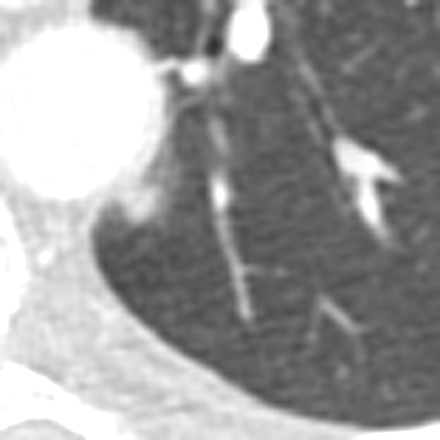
Chest CT, five enlarged axial slices from top to bottom, lung window.
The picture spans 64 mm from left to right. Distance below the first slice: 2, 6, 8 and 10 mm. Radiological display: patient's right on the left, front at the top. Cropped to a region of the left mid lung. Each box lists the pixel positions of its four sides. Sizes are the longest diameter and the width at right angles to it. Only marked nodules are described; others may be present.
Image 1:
A solid lesion is seen in the left mid lung; it measures about 7 x 5 mm on this slice. It is larger on the slices below. Its bounding box is left=130, top=186, right=168, bottom=230.
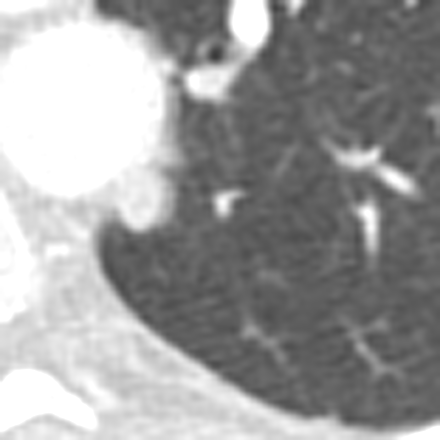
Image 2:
Solid lesion in the mid zone of the left lung, about 9 x 7 mm. It lies within left=119, top=170, right=168, bottom=230.
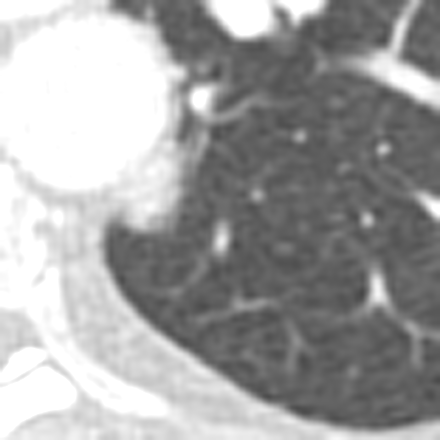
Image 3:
A solid lesion is seen in the left mid lung, abutting the mediastinal or hilar structures; it measures about 13 x 8 mm on this slice. Position: left=124, top=155, right=185, bottom=236.
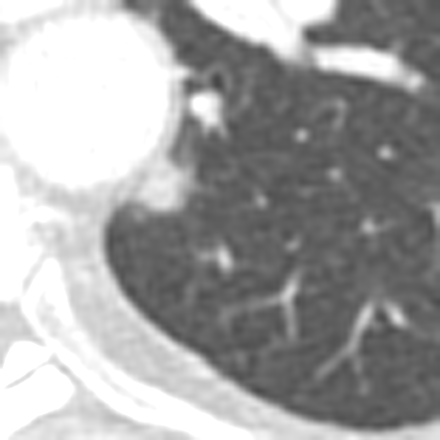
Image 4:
A solid lesion is seen in the left mid lung; it measures about 9 mm on this slice. Location on the image: left=141, top=164, right=196, bottom=219.
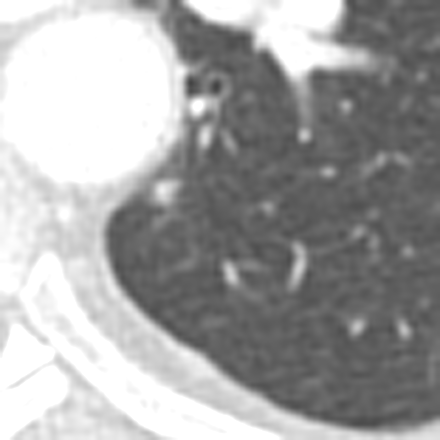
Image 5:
This slice shows a solid lesion of about 6 mm in the mid zone of the left lung. This slice passes near its lower edge. Its bounding box is left=152, top=181, right=185, bottom=213.
IMPRESSION: Solid lesion in the mid zone of the left lung, up to 13 mm on these images.